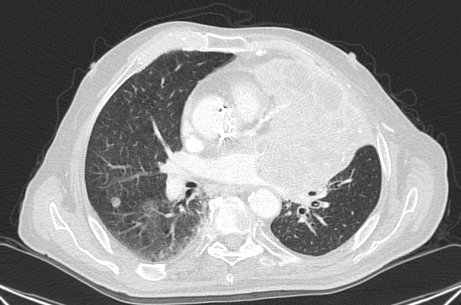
CT of the lungs, four axial slices from top to bottom, lung window (level -500, width 1500 HU).
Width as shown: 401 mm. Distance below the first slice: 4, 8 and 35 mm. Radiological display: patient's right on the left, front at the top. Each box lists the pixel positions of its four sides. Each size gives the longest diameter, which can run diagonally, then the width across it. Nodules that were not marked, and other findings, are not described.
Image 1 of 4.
This slice shows a solid nodule of about 0.8 x 0.7 cm in the right lung, posterior. Its bounding box is left=111, top=198, right=120, bottom=205.
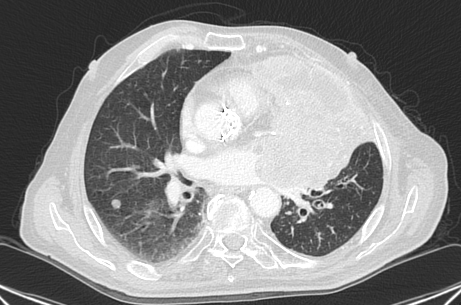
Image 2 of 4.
It measures about 0.8 x 0.8 cm on this slice. Position: left=112, top=200, right=120, bottom=208.
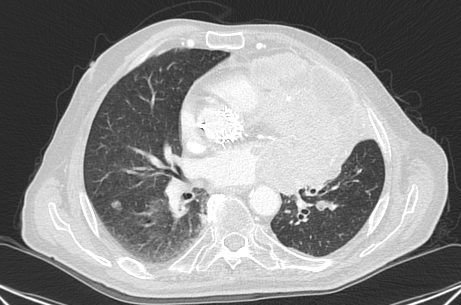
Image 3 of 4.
The nodule measures about 0.8 x 0.6 cm here. Its bounding box is left=112, top=201, right=121, bottom=208.
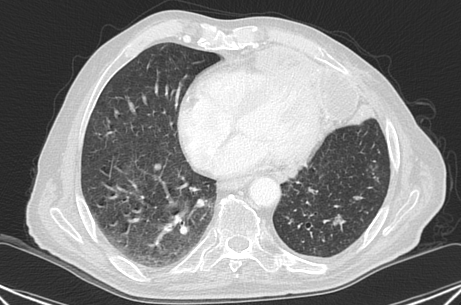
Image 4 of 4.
No nodule is recorded at this level.
Impression: Solid nodule in the right lung, up to 0.8 cm on these images.